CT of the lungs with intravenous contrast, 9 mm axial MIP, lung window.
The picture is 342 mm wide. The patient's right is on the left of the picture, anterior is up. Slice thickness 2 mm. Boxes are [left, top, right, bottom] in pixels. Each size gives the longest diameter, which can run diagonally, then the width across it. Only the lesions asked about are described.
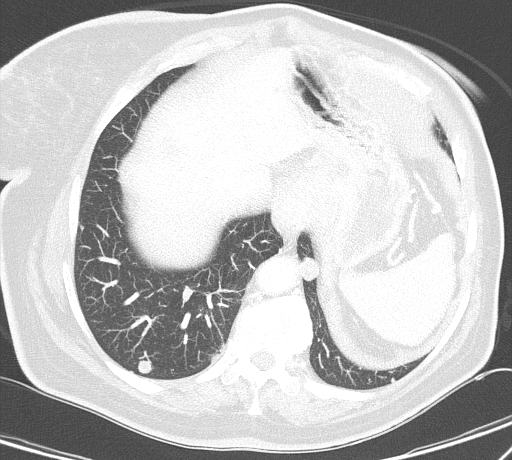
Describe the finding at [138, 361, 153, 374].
Round solid lung nodule in the right lower lobe, posteriorly, about 11 by 11 mm.
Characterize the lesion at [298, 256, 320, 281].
Round solid lung nodule in the left lower lobe, about 18 by 15 mm.